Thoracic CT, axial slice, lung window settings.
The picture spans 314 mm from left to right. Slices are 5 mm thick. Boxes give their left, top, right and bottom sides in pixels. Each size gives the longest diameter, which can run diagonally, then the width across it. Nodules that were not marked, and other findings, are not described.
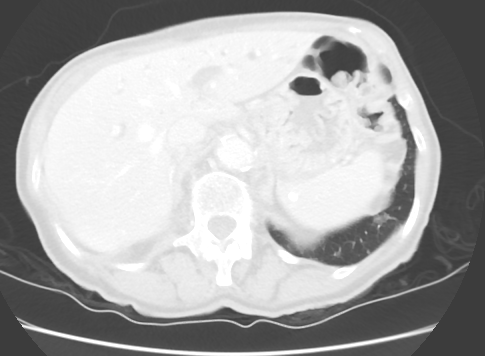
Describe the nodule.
There is a nodule in the left basal zone, posteriorly, measuring about 11 x 6 mm.
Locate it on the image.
Its bounding box is left=373, top=214, right=387, bottom=224.